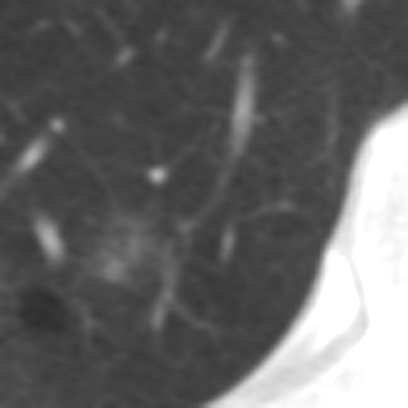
CT of the lungs, enlarged axial slice, lung window.
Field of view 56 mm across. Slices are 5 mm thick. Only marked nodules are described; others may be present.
A nodule is seen in the lung; it measures about 10 x 5 mm on this slice.